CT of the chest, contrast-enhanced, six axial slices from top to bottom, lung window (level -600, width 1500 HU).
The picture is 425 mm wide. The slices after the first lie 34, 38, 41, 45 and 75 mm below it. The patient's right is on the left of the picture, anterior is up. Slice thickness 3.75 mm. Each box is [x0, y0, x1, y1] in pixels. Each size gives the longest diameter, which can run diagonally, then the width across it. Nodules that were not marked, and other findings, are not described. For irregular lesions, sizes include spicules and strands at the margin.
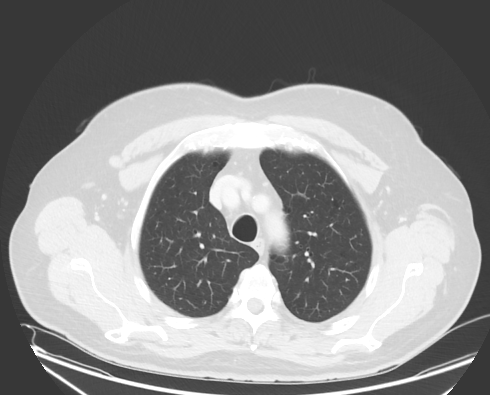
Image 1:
No marked nodule on this slice.
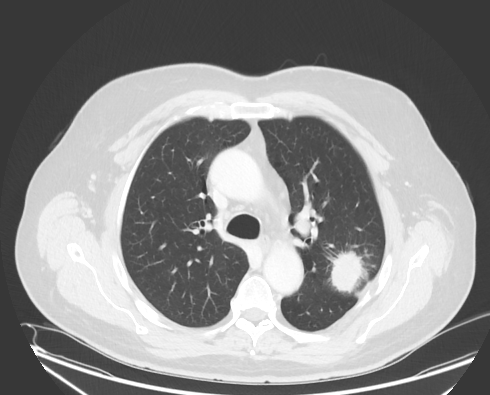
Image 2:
There is a solid lung mass in the left upper lung, peripheral, measuring about 34 by 26 mm. Position: [332, 253, 361, 291].
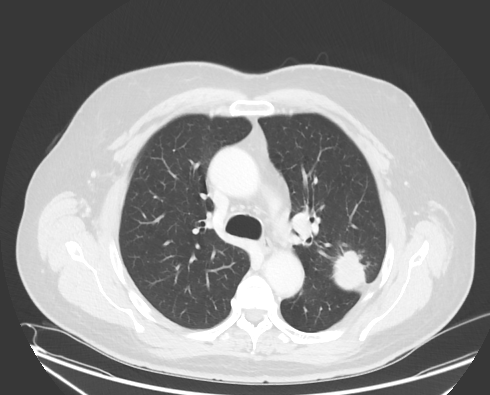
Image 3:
It measures about 35 by 26 mm on this slice. Its bounding box is [335, 251, 366, 289].
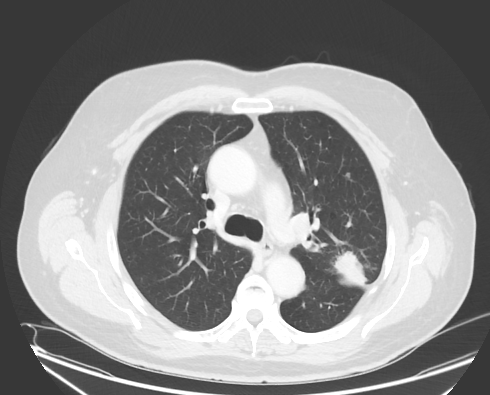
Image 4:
It measures about 32 by 19 mm on this slice. It lies within [335, 253, 365, 285].
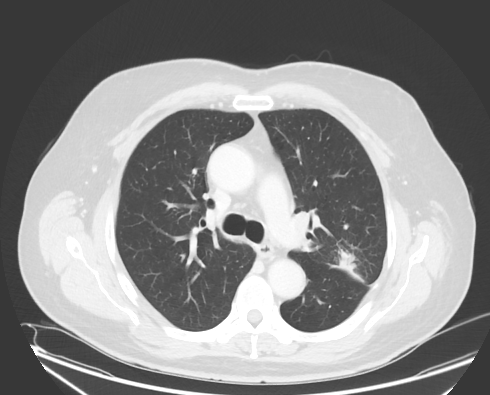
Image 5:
At this level it is about 19 by 14 mm. Position: [339, 251, 353, 270].
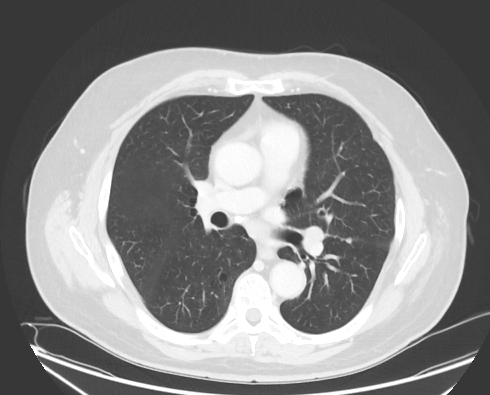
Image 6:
No nodule is recorded at this level.
Impression: Solid lung mass in the upper zone of the left lung, up to 35 mm on these images.